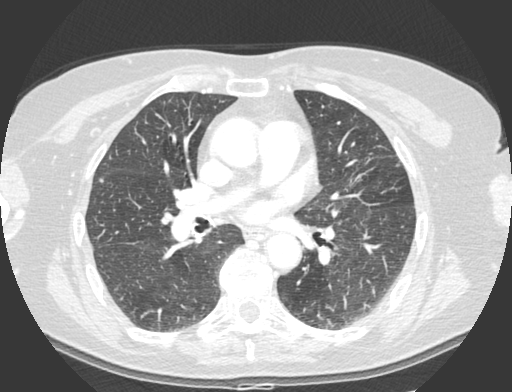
Chest CT with intravenous contrast, axial slice, lung window settings.
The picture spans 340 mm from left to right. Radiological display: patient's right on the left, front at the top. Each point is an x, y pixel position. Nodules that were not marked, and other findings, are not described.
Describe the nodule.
There is a nodule in the right lung, peripheral, measuring about 0.4 x 0.4 cm.
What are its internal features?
Distance to the pleura is about 4 mm.
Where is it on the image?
Position: (101, 180).